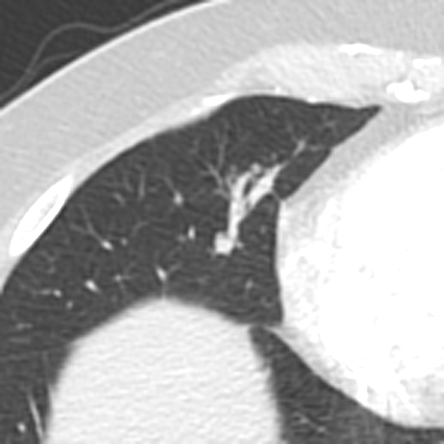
Chest CT, seven enlarged axial slices from top to bottom, lung window.
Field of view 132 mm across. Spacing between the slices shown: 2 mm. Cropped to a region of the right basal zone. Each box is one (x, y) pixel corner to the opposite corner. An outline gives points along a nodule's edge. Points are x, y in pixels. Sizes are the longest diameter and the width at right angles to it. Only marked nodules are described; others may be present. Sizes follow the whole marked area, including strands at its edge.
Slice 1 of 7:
An irregular mass or group of merging nodules is seen in the right basal zone; it measures about 3.2 x 1.1 cm on this slice. Outline: 280,166 265,168 248,197 248,181 260,172 260,166 240,178 231,229 226,236 216,238 220,254 236,250 242,220 272,193.
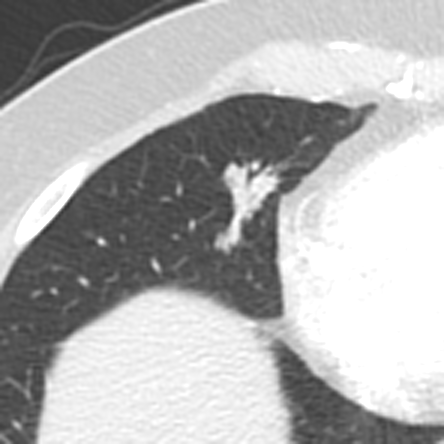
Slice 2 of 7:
There is a cluster of touching nodules or irregular nodule in the right basal lung, measuring about 2.9 x 1.8 cm. Outline: 274,168 250,182 247,166 225,166 222,178 234,199 234,223 216,239 225,253 242,244 239,227 251,223 281,187.
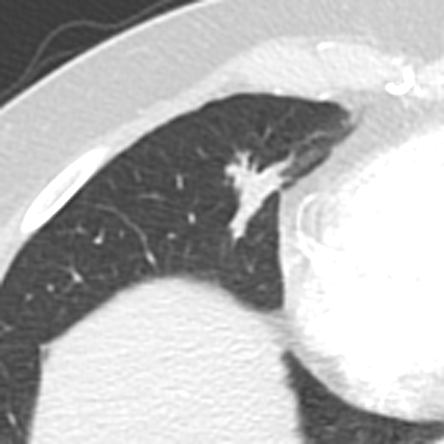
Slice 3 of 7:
Cluster of touching nodules or irregular nodule in the right basal zone, about 2.6 x 1.7 cm. It is dense throughout, with no ground-glass part. Location on the image: (226, 160) to (284, 239).
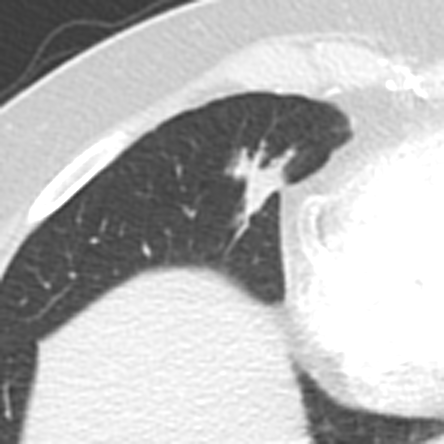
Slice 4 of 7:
Cluster of touching nodules or irregular nodule in the basal zone of the right lung, about 2.8 x 1.8 cm. Location on the image: (234, 141) to (296, 230).
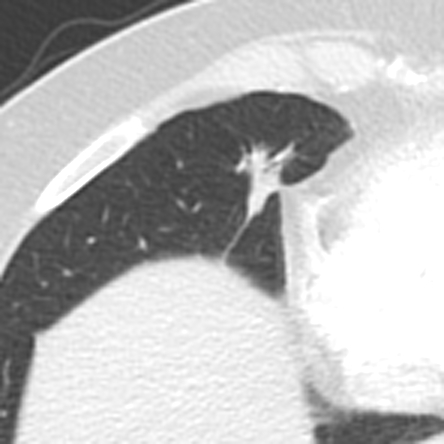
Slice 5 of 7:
Irregular nodule or cluster of touching nodules in the basal zone of the right lung, about 2.7 x 1.5 cm. Its bounding box is (237, 145) to (296, 224).
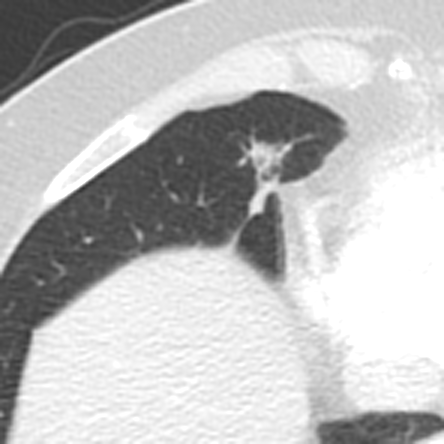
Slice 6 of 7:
An irregular nodule or cluster of touching nodules is seen in the right basal lung; it measures about 2.4 x 1.4 cm on this slice. Location on the image: (249, 141) to (293, 215).
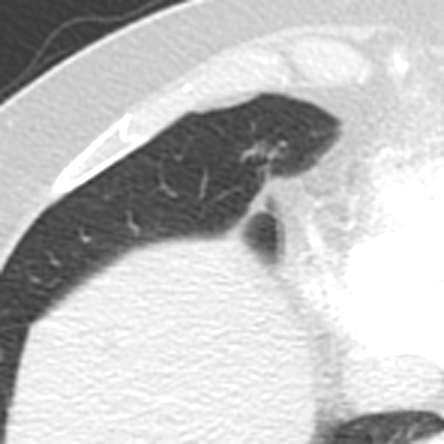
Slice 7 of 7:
Solid nodule in the basal zone of the right lung, about 1.3 x 0.7 cm. It lies within (244, 141) to (287, 161).
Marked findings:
Solid mass in the basal zone of the right lung, up to 3.2 cm on these images.